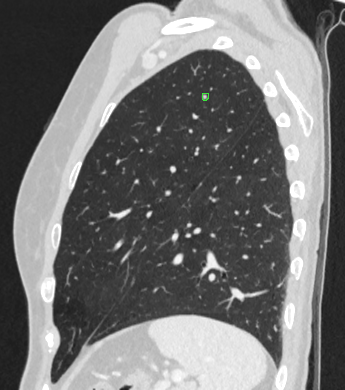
Chest CT, contrast-enhanced, sagittal reformat, lung window (level -450, width 1500 HU).
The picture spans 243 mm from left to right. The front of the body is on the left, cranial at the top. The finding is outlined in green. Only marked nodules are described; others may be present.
- Findings: A nodule is seen in the upper lobe; it measures about 0.4 x 0.4 cm on this plane.
- Impression: Nodule in the upper lobe, 0.4 cm in average diameter.